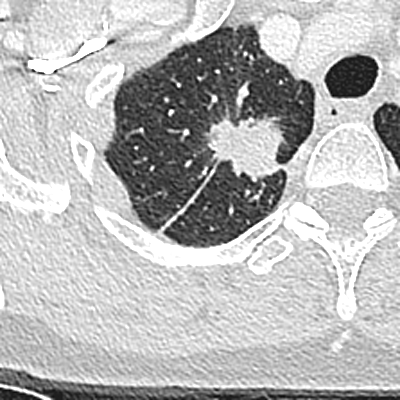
CT of the chest, enlarged axial slice, lung window (level -450, width 1500 HU).
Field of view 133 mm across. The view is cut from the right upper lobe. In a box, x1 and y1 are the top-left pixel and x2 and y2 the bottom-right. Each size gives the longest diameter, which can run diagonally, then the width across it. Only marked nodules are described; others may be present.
Findings: Solid lung nodule in the right upper lobe, about 26 by 22 mm. It is of uniform soft-tissue density and hides the vessels within it. Location on the image: x1=208 y1=119 x2=282 y2=178.
Impression: Solid lung nodule in the right upper lobe, 26 mm.